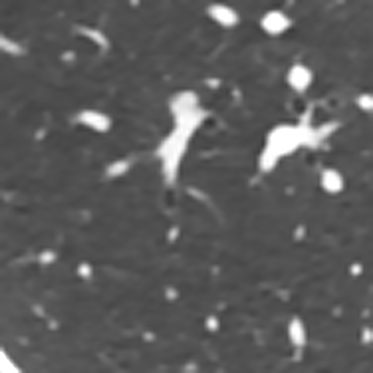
CT of the lungs, three enlarged axial slices from top to bottom, lung window.
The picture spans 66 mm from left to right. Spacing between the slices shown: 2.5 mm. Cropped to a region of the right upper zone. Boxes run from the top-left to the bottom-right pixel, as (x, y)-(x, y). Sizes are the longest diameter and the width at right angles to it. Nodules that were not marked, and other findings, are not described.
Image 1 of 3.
A solid lesion is seen in the upper zone of the right lung; it measures about 6 by 4 mm on this slice. This slice passes near its upper edge. Its bounding box is (175, 95)-(201, 122).
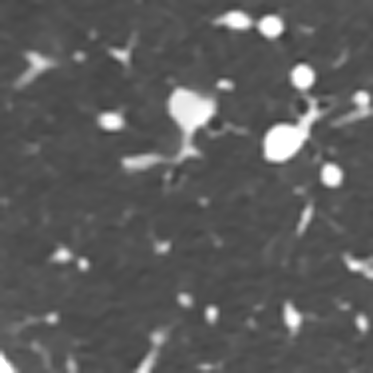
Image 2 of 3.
This slice shows a solid lesion of about 8 mm in the right upper zone, away from the chest wall. It is of uniform soft-tissue density and hides the vessels within it. Its bounding box is (171, 88)-(213, 134).
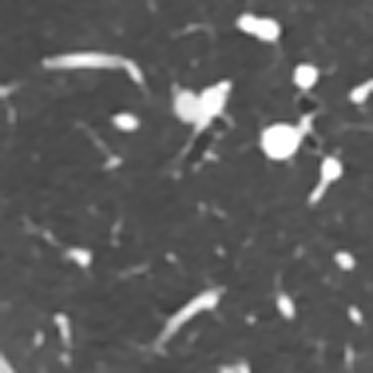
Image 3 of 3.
A solid lesion is seen in the right upper lung; it measures about 7 mm on this slice. Its bounding box is (175, 87)-(205, 122).
IMPRESSION: Solid lesion in the right upper lung. It has a volume of about 220 mm³ and a craniocaudal extent of 8 mm.